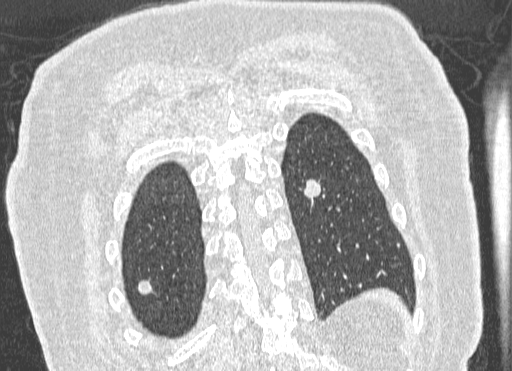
CT of the chest, contrast-enhanced, coronal reformat, lung window (level -600, width 1600 HU).
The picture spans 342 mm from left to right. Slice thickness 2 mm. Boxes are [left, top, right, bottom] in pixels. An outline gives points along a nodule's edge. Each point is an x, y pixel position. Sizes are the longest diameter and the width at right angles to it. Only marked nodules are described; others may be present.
Description: This plane shows two pulmonary nodules. (1) 12 x 11 mm solid nodule in the right basal lung, outline 140,280 138,284 139,292 143,295 149,294 153,290 149,283 149,280. (2) 14 x 13 mm solid nodule in the left lung, within [304, 180, 320, 198].
Summary: Multiple pulmonary nodules in both lungs, up to 14 mm here.